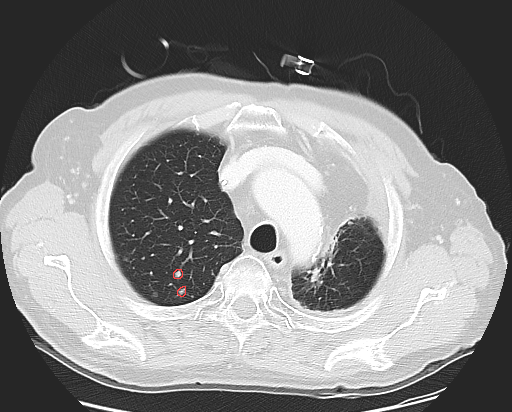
CT of the chest, contrast-enhanced, transverse slice, lung window settings.
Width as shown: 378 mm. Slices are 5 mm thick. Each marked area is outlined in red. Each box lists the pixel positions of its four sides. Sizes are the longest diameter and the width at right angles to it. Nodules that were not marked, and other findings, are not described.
Findings: There are two pulmonary nodules on this slice. (1) Nodule, 0.7 x 0.5 cm, in the right upper lung, posterior, away from the chest wall, within left=174, top=270, right=181, bottom=277. (2) 0.6 x 0.5 cm nodule in the right upper zone, posteriorly, subpleural, within left=178, top=287, right=184, bottom=295.
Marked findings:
Two pulmonary nodules in the right lung, the largest 0.7 cm on this slice.